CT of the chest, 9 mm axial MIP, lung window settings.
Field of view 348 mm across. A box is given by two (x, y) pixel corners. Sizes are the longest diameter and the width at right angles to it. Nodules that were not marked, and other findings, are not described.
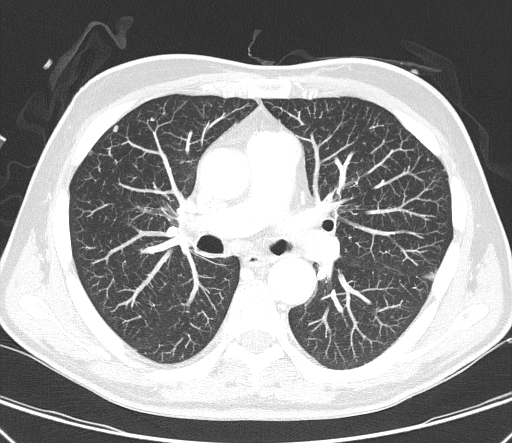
On this image: This projection shows a nodule of about 0.6 x 0.4 cm in the mid zone of the right lung, anteriorly. Position: (113, 125)-(119, 132).
Summary: Right mid zone: nodule, mean diameter 0.5 cm.